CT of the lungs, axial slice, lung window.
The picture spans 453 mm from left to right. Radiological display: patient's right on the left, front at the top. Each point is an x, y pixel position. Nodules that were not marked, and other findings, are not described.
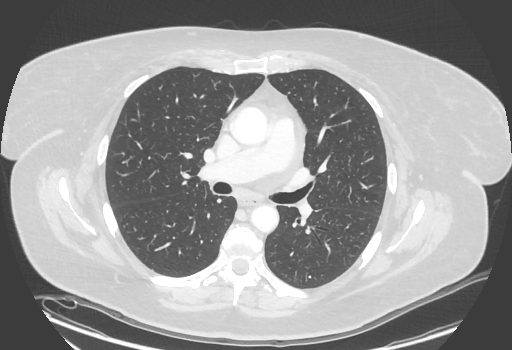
Description: Pulmonary nodule in the left mid zone, posterior, peripheral, about 4 mm. Location on the image: (310, 277).
Summary: Pulmonary nodule in the left mid zone, 4 mm in average diameter.